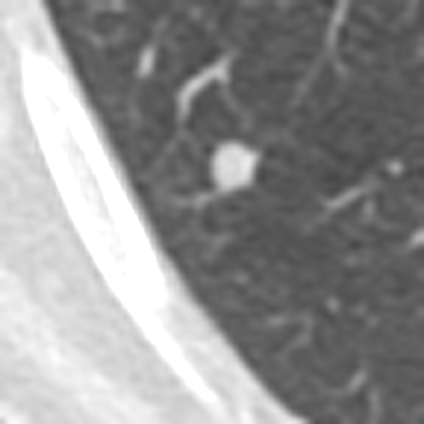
CT of the chest, series of three magnified axial images, cranial to caudal, lung window.
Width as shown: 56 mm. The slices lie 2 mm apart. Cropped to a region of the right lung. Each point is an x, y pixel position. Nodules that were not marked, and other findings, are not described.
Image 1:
A solid nodule is seen in the right lung, close to the pleura; it measures about 6 mm on this slice. Location on the image: (237, 167).
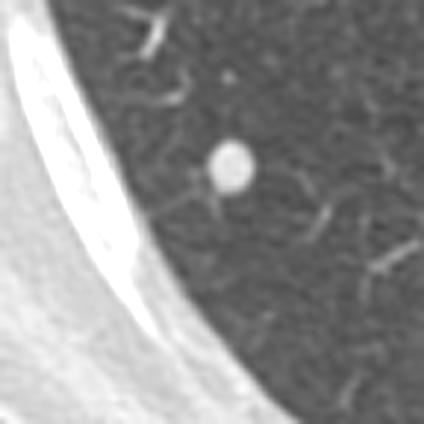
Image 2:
This slice shows a solid nodule of about 7 mm in the right lung, subpleural. It is of uniform soft-tissue density and hides the vessels within it. Position: (235, 167).
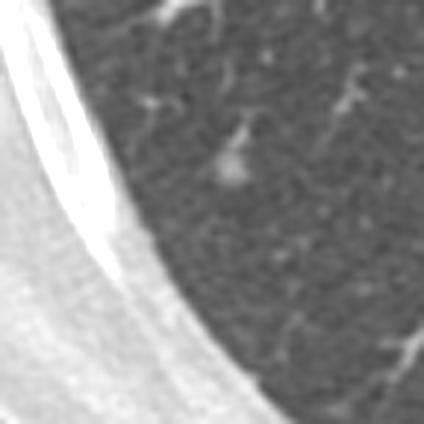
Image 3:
A solid nodule is seen in the right lung; it measures about 5 mm on this slice. It lies at (233, 172).
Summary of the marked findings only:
Solid nodule in the right lung. It measures 7 mm on its widest slice and 6 mm from top to bottom, volume about 160 mm³.